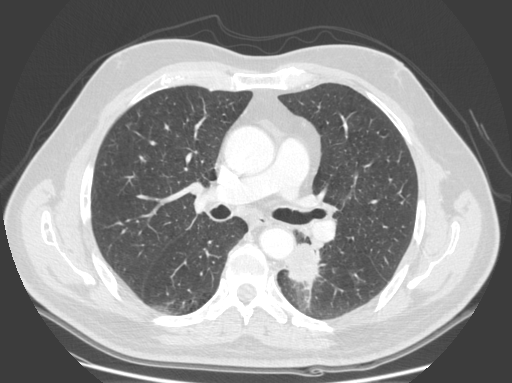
CT of the chest, contrast-enhanced, whole-chest slice followed by magnified views.
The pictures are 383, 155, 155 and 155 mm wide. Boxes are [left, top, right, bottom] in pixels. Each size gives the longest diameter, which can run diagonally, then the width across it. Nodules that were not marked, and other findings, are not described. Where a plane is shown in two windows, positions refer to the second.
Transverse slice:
There is a solid mass in the left mid zone, posterior, against the mediastinum or hilum, measuring about 32 x 26 mm. It lies within [287, 244, 318, 285].
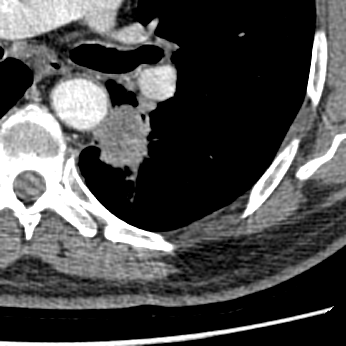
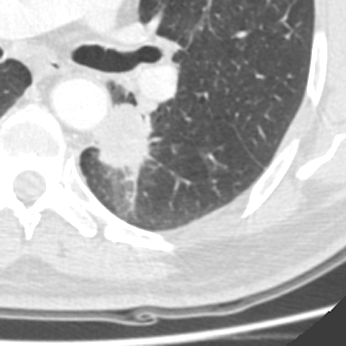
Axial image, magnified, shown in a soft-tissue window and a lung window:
This slice shows a solid mass of about 32 x 26 mm in the lung, against the mediastinum or hilum. On the soft-tissue window it remains visible, about 50 HU. Location on the image: [96, 105, 149, 174].
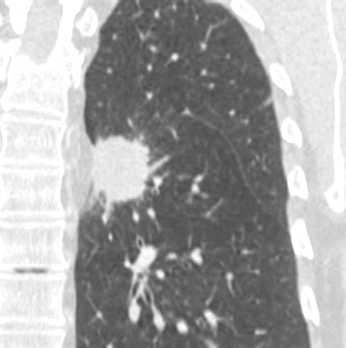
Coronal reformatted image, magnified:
A solid mass is seen in the lung; it measures about 31 x 27 mm on this plane. Location on the image: [94, 139, 148, 202].
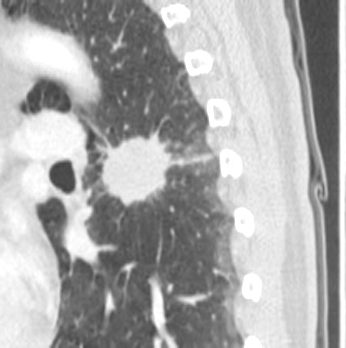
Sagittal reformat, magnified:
A solid mass is seen in the lung; it measures about 33 x 28 mm on this plane. Position: [104, 139, 172, 202].
IMPRESSION: Solid mass in the left mid lung. It has a volume of about 11 mL and a craniocaudal extent of 29 mm.